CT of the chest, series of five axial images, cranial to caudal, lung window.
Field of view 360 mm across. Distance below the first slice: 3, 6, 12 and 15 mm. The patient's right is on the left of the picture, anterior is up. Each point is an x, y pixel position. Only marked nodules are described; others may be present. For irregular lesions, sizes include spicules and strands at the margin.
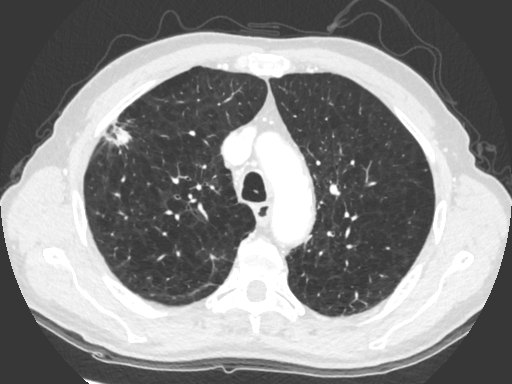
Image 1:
A cluster of touching nodules or irregular nodule is seen in the right upper lung, anteriorly; it measures about 12 x 11 mm on this slice. Location on the image: (123, 137).
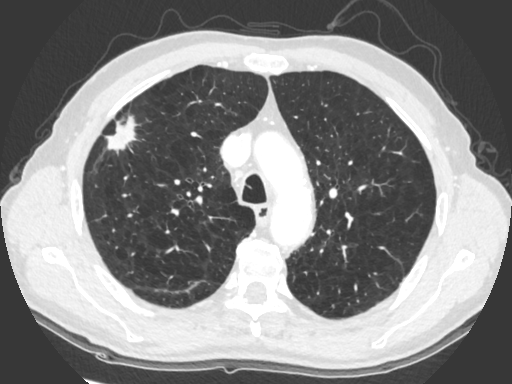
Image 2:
This slice shows an irregular nodule or cluster of touching nodules of about 27 x 17 mm in the right upper zone, anteriorly. Location on the image: (124, 134).
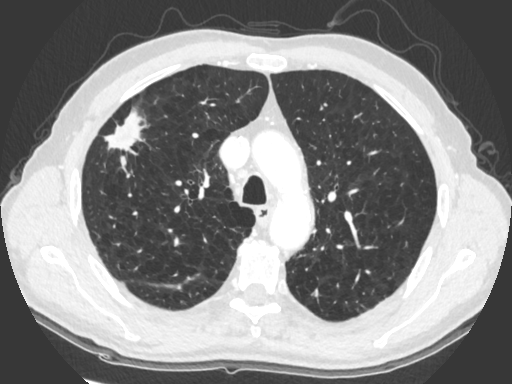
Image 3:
There is an irregular mass or group of merging nodules in the upper zone of the right lung, anterior, peripheral, measuring about 30 x 21 mm. It is of uniform soft-tissue density and hides the vessels within it. It lies at (125, 136).
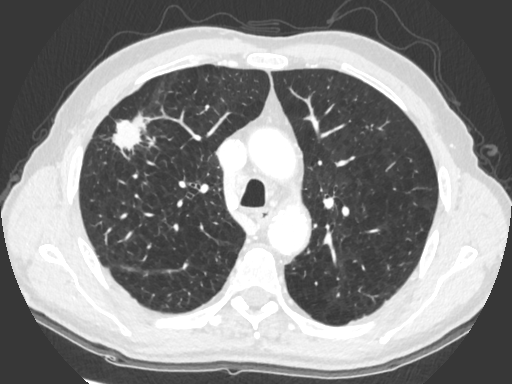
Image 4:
A cluster of touching nodules or irregular nodule is seen in the upper zone of the right lung, anterior, subpleural; it measures about 26 x 20 mm on this slice. Location on the image: (128, 134).
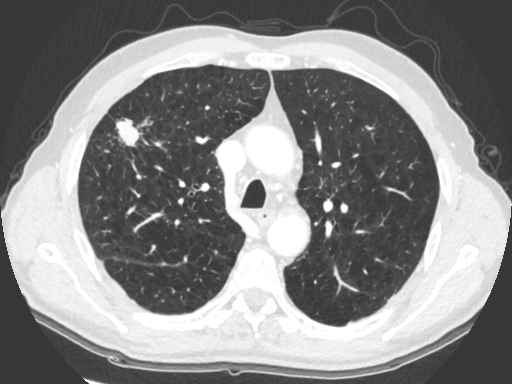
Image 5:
A solid nodule is seen in the right upper lung, anterior; it measures about 19 x 12 mm on this slice. Position: (129, 134).
Conclusion: Solid mass in the upper zone of the right lung, up to 30 mm on these images.